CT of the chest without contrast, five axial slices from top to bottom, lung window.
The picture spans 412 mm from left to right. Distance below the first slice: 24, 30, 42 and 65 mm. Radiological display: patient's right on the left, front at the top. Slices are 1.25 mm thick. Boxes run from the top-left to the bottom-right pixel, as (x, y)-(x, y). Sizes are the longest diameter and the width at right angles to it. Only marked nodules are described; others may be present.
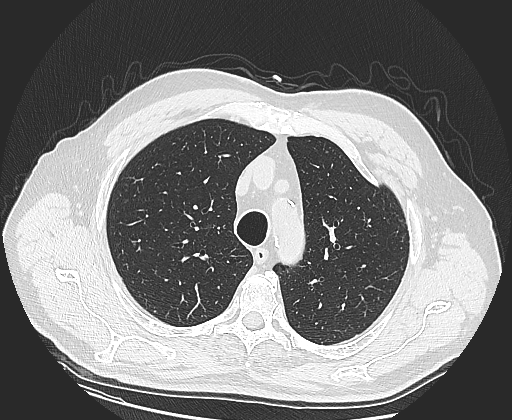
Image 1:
No nodule is recorded at this level.
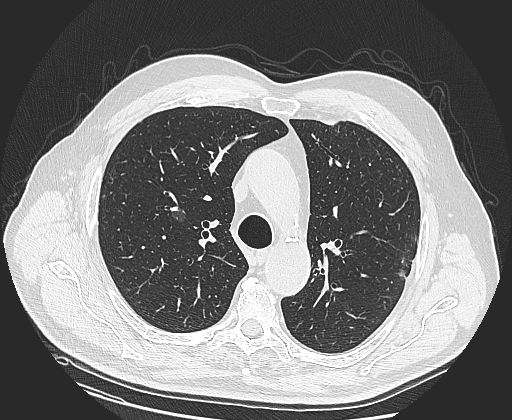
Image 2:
There is a pulmonary nodule in the left lung, measuring about 6 mm. Its bounding box is (398, 270)-(405, 276).
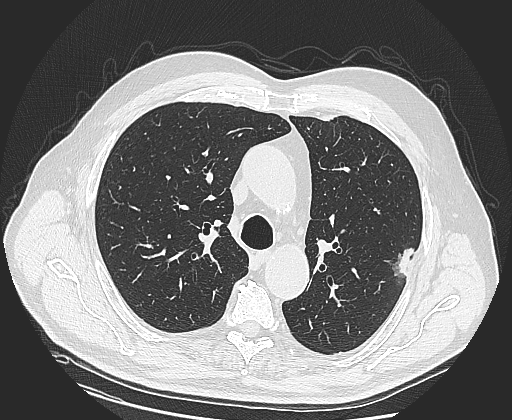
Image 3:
It measures about 28 x 14 mm on this slice. Position: (392, 248)-(414, 277).
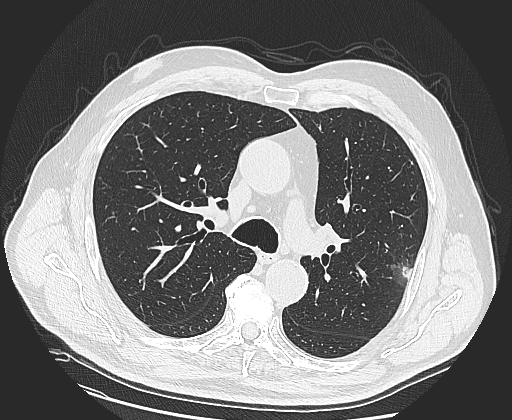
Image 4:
At this level it is about 12 x 9 mm. Location on the image: (403, 266)-(412, 279).
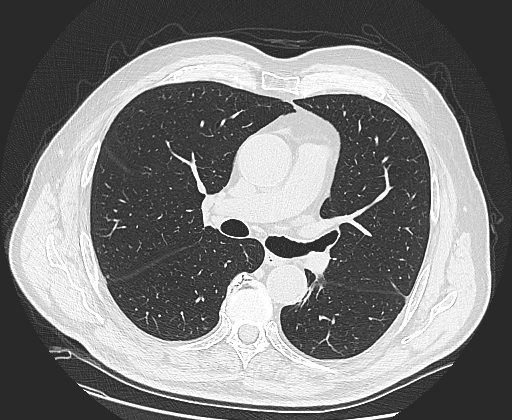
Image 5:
No nodule is recorded at this level.
Summary: Pulmonary nodule in the left lung, up to 28 mm on these images.